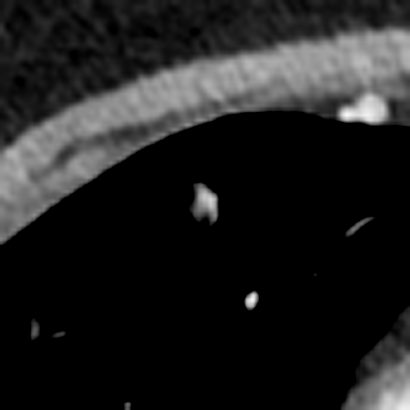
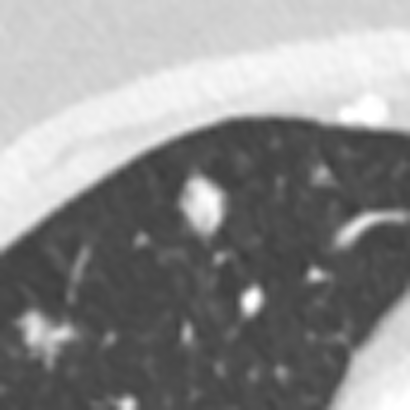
Chest CT, several views of one nodule.
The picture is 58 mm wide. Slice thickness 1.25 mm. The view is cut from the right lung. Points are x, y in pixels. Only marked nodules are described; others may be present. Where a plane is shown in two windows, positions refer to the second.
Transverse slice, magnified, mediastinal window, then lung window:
This slice shows two pulmonary nodules. (1) 8 by 5 mm nodule in the right lung, at (39, 329). (2) 11 by 7 mm solid nodule in the right lung, close to the pleura, at (199, 201).
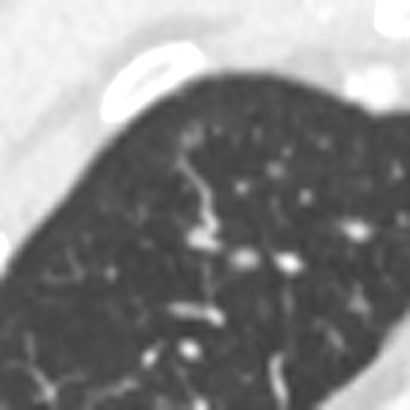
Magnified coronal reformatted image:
This plane shows three pulmonary nodules. (1) Nodule, 4 mm, in the right lung, at (194, 137). (2) 4 mm solid nodule in the right lung, at (204, 236). (3) 4 mm solid nodule in the right lung, at (250, 258).
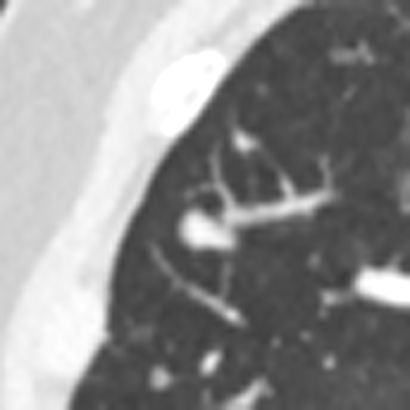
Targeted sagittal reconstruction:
Two nodules are seen on this plane. (1) Solid nodule, 8 by 5 mm, in the right lung, at (194, 232). (2) 5 by 3 mm nodule in the right lung, at (244, 144).
Impression: Multiple pulmonary nodules in the right lung.